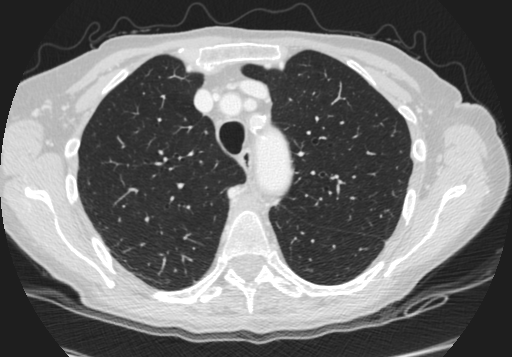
CT of the chest with intravenous contrast, five axial slices from top to bottom, lung window settings.
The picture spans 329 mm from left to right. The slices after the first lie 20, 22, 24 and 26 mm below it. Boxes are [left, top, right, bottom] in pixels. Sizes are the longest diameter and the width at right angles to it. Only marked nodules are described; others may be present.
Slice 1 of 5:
No nodule is marked on this slice.
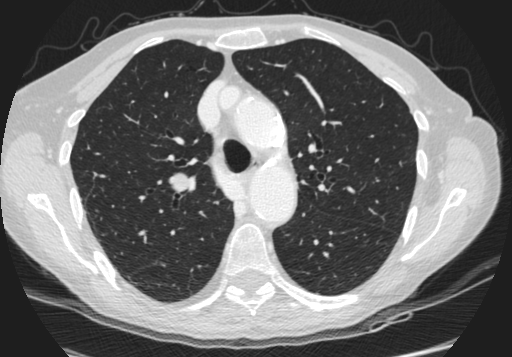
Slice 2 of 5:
Solid nodule in the right upper zone, about 1.1 x 1.0 cm. Its bounding box is [174, 175, 188, 191].
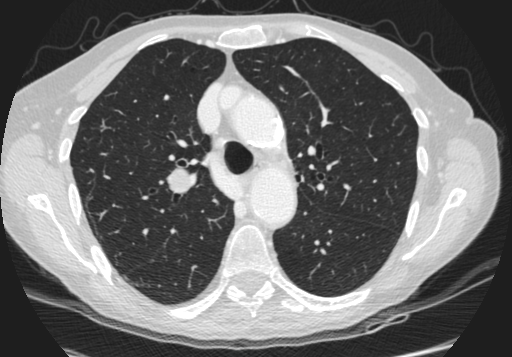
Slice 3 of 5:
This slice shows a round solid nodule of about 1.4 x 1.4 cm in the right upper zone. It is dense throughout, with no ground-glass part. Its bounding box is [171, 171, 191, 192].
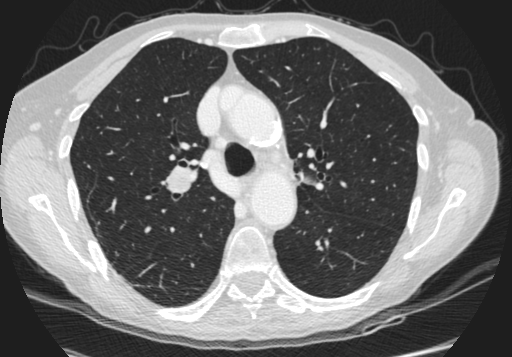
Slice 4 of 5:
This slice shows a solid nodule of about 1.7 x 1.5 cm in the right upper lung. Location on the image: [170, 167, 190, 192].
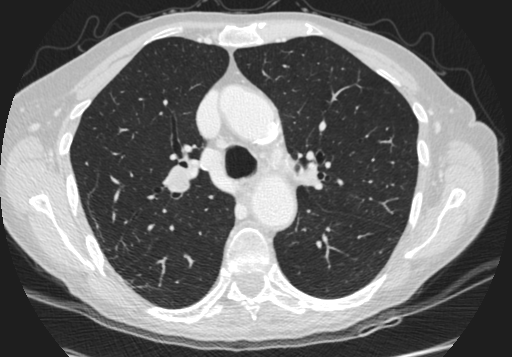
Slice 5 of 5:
This slice shows an oval solid nodule of about 1.7 x 1.3 cm in the upper zone of the right lung. Location on the image: [169, 166, 188, 192].
Conclusion: Solid nodule in the upper zone of the right lung, up to 1.7 cm on these images.